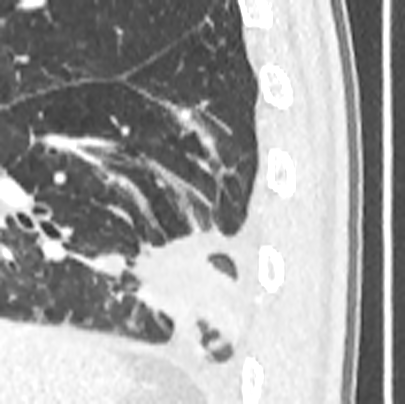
Chest CT, magnified sagittal reconstruction, lung window.
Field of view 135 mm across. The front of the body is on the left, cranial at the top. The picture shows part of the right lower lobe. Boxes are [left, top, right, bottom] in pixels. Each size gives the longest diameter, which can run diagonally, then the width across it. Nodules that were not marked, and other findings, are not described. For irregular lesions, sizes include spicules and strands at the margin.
- Findings: This plane shows a solid lung mass of about 43 by 36 mm in the right lower lobe.
- Appearance: It is of uniform soft-tissue density and hides the vessels within it.
- Position: [134, 228, 257, 321].